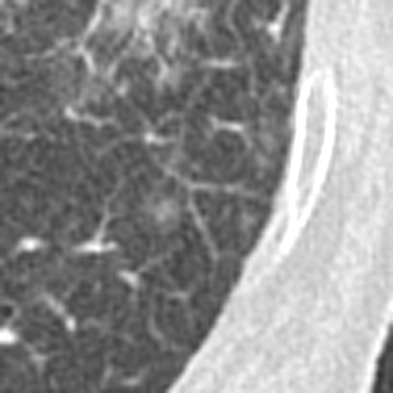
Thoracic CT, five magnified axial slices from top to bottom, lung window.
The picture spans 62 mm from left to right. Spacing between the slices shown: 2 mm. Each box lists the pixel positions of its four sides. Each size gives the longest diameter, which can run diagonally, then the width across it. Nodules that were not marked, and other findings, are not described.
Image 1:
This slice shows a solid nodule of about 4 mm in the lung. This slice passes near its upper edge. It lies within left=151, top=197, right=177, bottom=221.
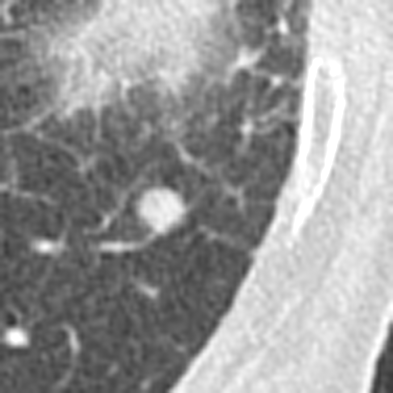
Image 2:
This slice shows a solid nodule of about 8 mm in the lung. Location on the image: left=138, top=192, right=187, bottom=237.
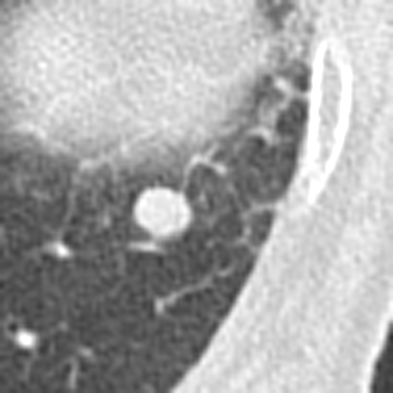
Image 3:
There is a solid nodule in the lung, measuring about 10 x 8 mm. Location on the image: left=138, top=188, right=195, bottom=237.
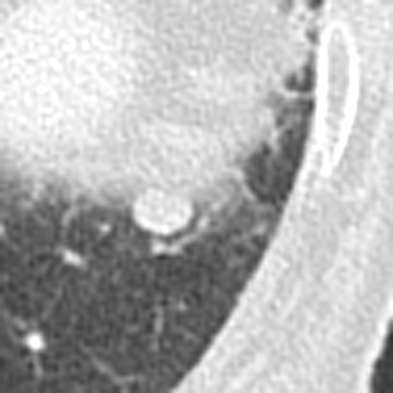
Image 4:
A solid nodule is seen in the lung; it measures about 10 x 8 mm on this slice. It is dense throughout, with no ground-glass part. Location on the image: left=134, top=192, right=195, bottom=237.
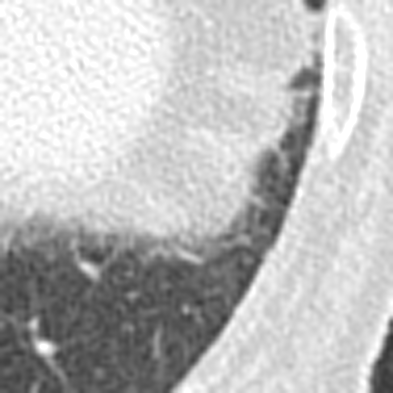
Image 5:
A solid nodule is seen in the lung; it measures about 8 x 5 mm on this slice. Its bounding box is left=142, top=205, right=187, bottom=237.
IMPRESSION: Solid nodule in the lung. It has a volume of about 400 mm³ and a craniocaudal extent of 9 mm.